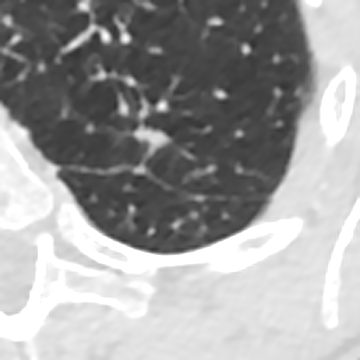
CT of the chest, transverse slice, magnified, lung window.
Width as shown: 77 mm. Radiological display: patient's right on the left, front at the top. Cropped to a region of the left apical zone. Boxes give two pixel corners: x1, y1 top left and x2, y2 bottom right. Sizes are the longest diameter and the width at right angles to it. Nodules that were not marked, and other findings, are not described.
{"findings": "There is a solid lung nodule in the left apical lung, measuring about 0.8 x 0.5 cm.", "position": "It lies within x1=135 y1=128 x2=172 y2=152."}